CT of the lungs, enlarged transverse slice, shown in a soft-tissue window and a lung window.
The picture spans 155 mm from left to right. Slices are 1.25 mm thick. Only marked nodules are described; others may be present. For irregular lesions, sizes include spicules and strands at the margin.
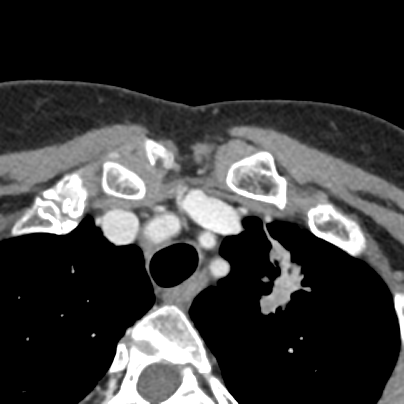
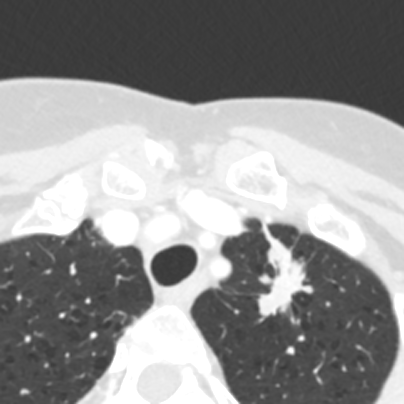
- Findings: A lobulated or irregular solid mass is seen in the lung; it measures about 35 x 19 mm on this slice.
- Appearance: It is of uniform soft-tissue density and hides the vessels within it. On the soft-tissue window it remains visible, about 80 HU.
- Impression: Solid mass in the lung, 35 mm.